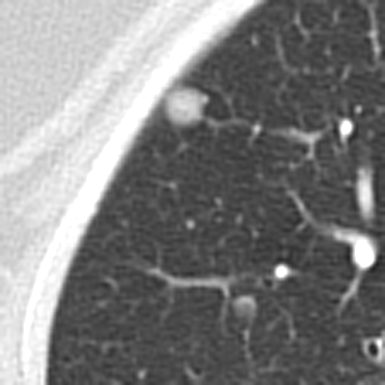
CT of the chest, enlarged axial slice, lung window (level -550, width 1400 HU).
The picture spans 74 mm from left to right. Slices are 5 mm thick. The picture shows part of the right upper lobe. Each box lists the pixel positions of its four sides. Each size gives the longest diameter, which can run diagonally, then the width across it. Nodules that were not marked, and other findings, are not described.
A lung nodule is seen in the right upper lobe, peripheral; it measures about 10 x 8 mm on this slice. Location on the image: left=164, top=85, right=210, bottom=125.